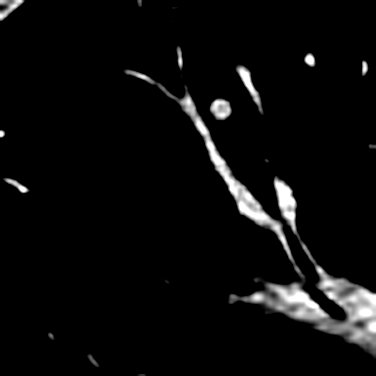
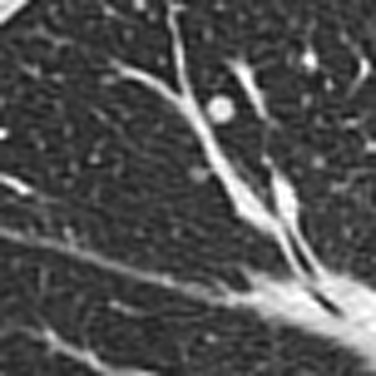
Chest CT, axial slice, magnified, shown in a soft-tissue window and a lung window.
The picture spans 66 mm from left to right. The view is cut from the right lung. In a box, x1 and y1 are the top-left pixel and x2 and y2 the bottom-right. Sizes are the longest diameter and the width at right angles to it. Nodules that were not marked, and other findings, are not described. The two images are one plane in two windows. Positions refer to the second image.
{"findings": "This slice shows two pulmonary nodules. (1) Lung nodule, 3 mm, in the right lung, within x1=193 y1=168 x2=207 y2=185. (2) 6 by 4 mm lung nodule in the right lung, surrounded by aerated lung, within x1=213 y1=99 x2=236 y2=130.", "impression": "Multiple pulmonary nodules, up to 6 mm here."}